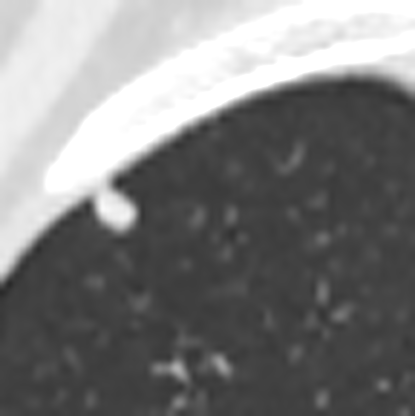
Chest CT, magnified sagittal reformatted image, lung window settings.
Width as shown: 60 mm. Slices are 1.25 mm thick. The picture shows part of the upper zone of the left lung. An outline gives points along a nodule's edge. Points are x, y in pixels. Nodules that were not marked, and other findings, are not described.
{"findings": "A solid pulmonary nodule is seen in the upper zone of the left lung; it measures about 7 mm on this plane.", "position": "Its outline runs through (108, 191) (99, 203) (100, 222) (114, 233) (127, 233) (137, 218) (136, 203) (122, 191).", "impression": "Solid pulmonary nodule in the upper zone of the left lung, mean diameter 6 mm."}